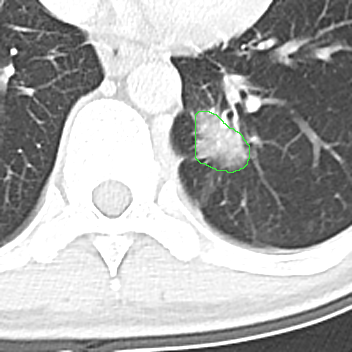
CT of the lungs, magnified axial slice, lung window.
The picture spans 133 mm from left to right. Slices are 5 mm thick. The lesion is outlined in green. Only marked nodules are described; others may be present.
Findings: This slice shows a solid nodule of about 2.6 x 1.8 cm in the lung.